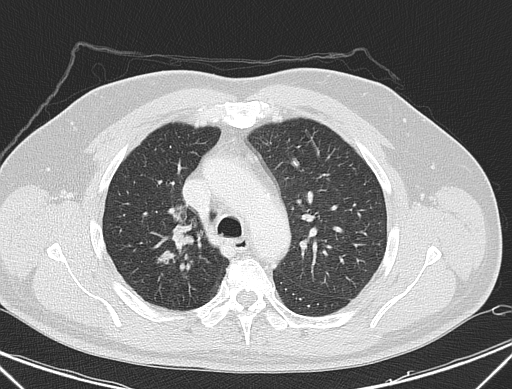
Chest CT, contrast-enhanced, axial slice at the level of the upper lung zones, lung window settings.
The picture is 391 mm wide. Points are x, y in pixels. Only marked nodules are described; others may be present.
Findings: There are five pulmonary nodules on this slice. (1) 1.5 x 1.0 cm solid nodule in the right upper lobe, at (168, 255). (2) Solid nodule, 1.5 x 1.2 cm, in the right upper lobe, at (181, 214). (3) Solid nodule, 1.7 x 1.0 cm, in the right upper lobe, at (179, 237). (4) Nodule, 0.9 x 0.6 cm, in the right upper zone, at (194, 221). (5) 0.6 x 0.5 cm nodule in the upper zone of the right lung, against the mediastinum or hilum, at (200, 233).
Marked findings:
Five pulmonary nodules in the right lung, the largest 1.7 cm on this slice.